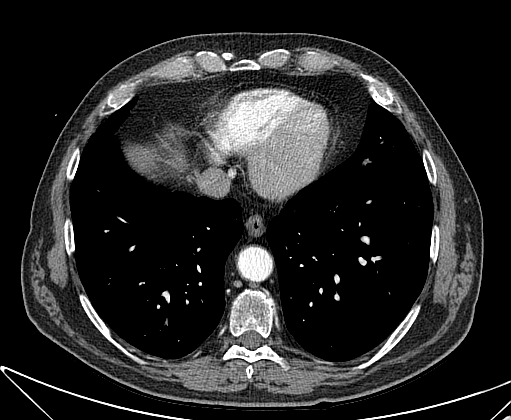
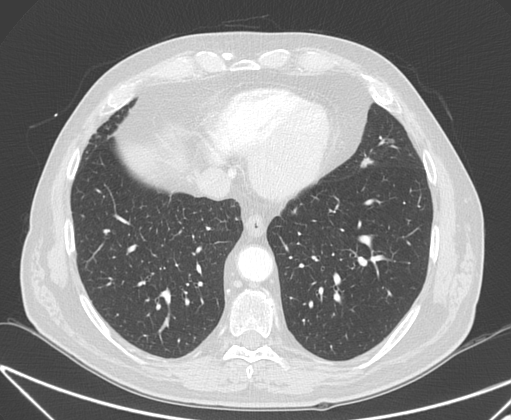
CT of the chest with intravenous contrast, axial image, shown in a soft-tissue window and a lung window.
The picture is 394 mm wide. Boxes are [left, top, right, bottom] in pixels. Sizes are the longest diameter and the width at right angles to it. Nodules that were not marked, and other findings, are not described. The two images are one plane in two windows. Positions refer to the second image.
- Findings: A solid lung nodule is seen in the left lower zone, anteriorly, surrounded by aerated lung; it measures about 10 x 7 mm on this slice.
- Position: It lies within [361, 157, 371, 168].
- Impression: Left lower lung: solid lung nodule, 10 mm.